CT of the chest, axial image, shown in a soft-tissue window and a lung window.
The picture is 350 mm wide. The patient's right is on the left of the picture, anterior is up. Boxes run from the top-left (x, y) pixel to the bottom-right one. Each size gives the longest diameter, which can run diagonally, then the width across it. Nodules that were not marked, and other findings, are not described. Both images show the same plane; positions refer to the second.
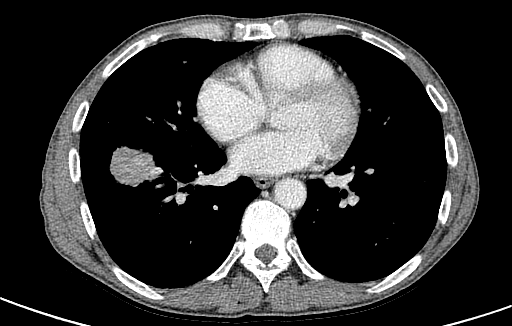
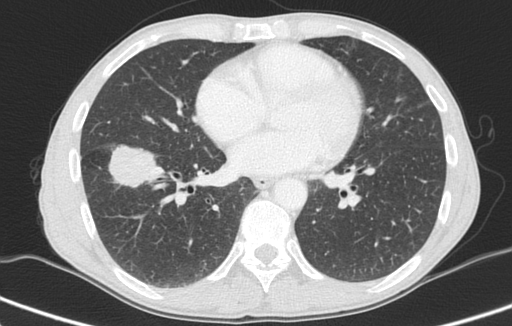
- Findings: This slice shows a solid mass of about 37 x 30 mm in the right lung, surrounded by aerated lung.
- Appearance: It is of uniform soft-tissue density and hides the vessels within it. It is of soft-tissue attenuation, about 60 HU.
- Position: Its bounding box is (109, 144) to (161, 188).
- Impression: Solid mass in the right lung, 37 mm.